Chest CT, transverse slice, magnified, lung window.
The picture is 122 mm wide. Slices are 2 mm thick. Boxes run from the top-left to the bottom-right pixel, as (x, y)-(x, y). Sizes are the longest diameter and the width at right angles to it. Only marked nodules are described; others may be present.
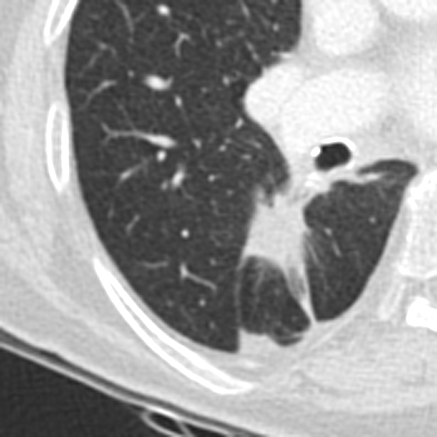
FINDINGS: Solid mass in the lung, about 2.0 x 1.8 cm. Its bounding box is (246, 198)-(303, 268).